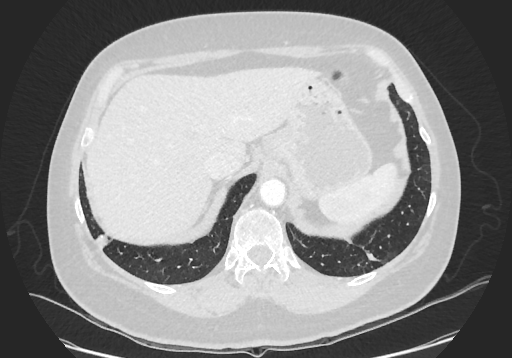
CT of the lungs with intravenous contrast, whole-chest slice followed by magnified views.
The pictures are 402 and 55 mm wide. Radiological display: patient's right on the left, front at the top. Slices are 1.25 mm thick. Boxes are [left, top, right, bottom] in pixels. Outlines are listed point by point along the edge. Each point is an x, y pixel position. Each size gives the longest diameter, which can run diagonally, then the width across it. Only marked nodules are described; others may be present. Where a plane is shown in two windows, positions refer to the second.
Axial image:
This slice shows two pulmonary nodules. (1) Solid nodule, 11 by 8 mm, in the right lower lobe, within [97, 236, 107, 249]. (2) Solid nodule, 8 by 5 mm, in the left lower lobe, posterior, within [367, 254, 376, 260].
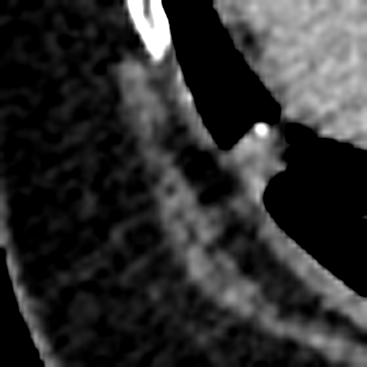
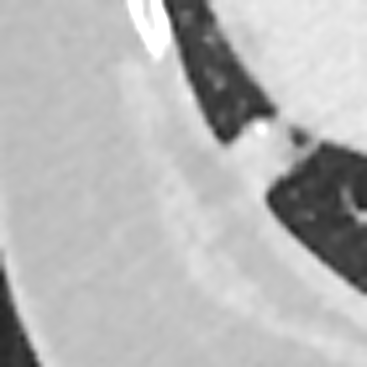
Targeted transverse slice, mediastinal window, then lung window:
A solid nodule is seen in the right lower lobe; it measures about 11 by 8 mm on this slice. It is dense throughout, with no ground-glass part. Outline: 255,126 242,138 236,164 266,196 293,163 280,132.
Summary: These slices show multiple nodules in both lungs.